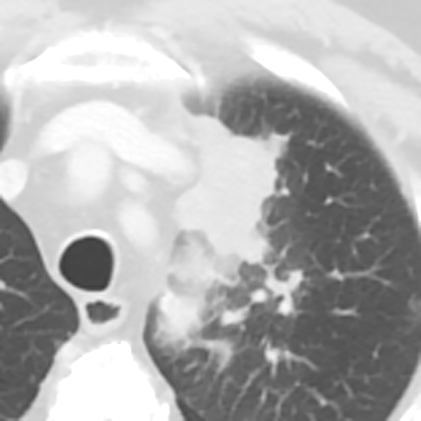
Chest CT, targeted transverse slice, lung window (level -600, width 1600 HU).
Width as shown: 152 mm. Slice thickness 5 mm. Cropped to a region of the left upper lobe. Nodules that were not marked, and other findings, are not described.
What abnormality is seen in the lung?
There is a lobulated or irregular solid lung mass in the left upper lobe, against the mediastinum or hilum, measuring about 92 by 49 mm.